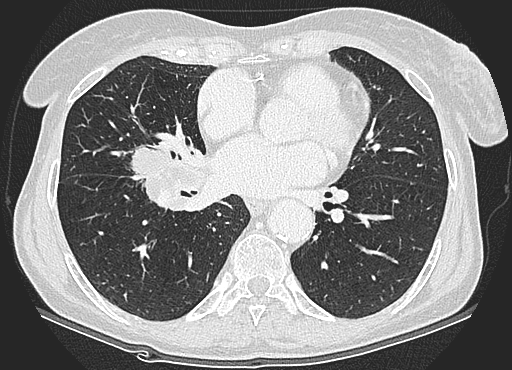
CT of the lungs, contrast-enhanced, series of six axial images, cranial to caudal, lung window.
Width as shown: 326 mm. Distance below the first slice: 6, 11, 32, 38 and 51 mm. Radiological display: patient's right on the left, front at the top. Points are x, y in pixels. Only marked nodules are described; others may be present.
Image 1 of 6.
Solid lung mass in the right lung, about 49 by 43 mm. It contains a lucency, either an air bronchogram or cavitation. Location on the image: (176, 175).
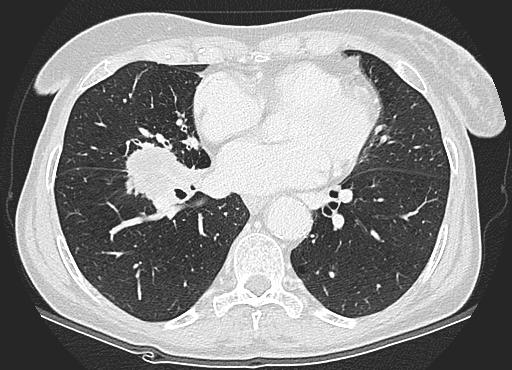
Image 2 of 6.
A solid lung mass is seen in the right lung; it measures about 52 by 42 mm on this slice. Position: (156, 173).
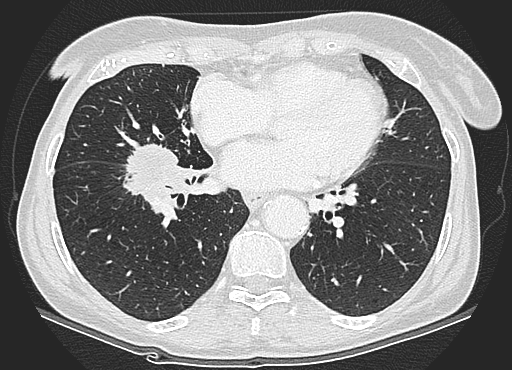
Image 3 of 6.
Two lesions are seen on this slice. (1) Solid lung mass, 51 by 42 mm, in the right lung, at (155, 173). (2) Nodule, 7 by 5 mm, in the left lower lung, anteriorly, at (389, 124).
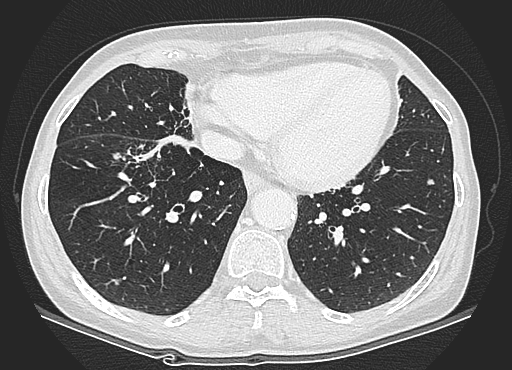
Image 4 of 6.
This slice shows a nodule of about 4 mm in the left lower zone. It lies at (431, 182).
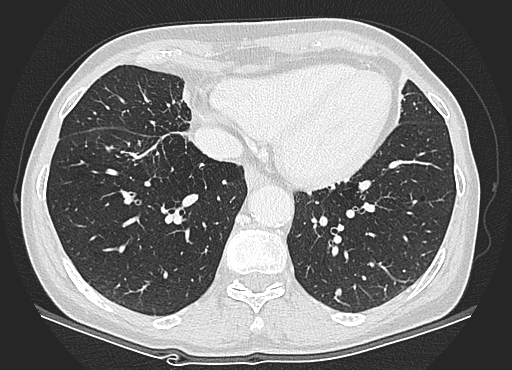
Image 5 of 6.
This slice shows a nodule of about 5 mm in the lower zone of the left lung, posterior, close to the pleura. It lies about 8 mm from the chest wall pleura. Position: (339, 292).
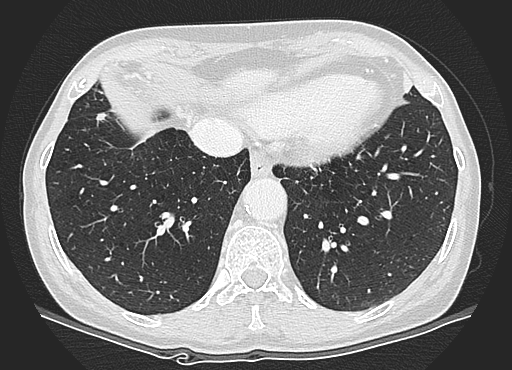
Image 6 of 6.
A solid nodule is seen in the right lower zone, anterior; it measures about 6 mm on this slice. It is dense throughout, with no ground-glass part. Location on the image: (101, 116).
Summary: Multiple pulmonary lesions in both lungs.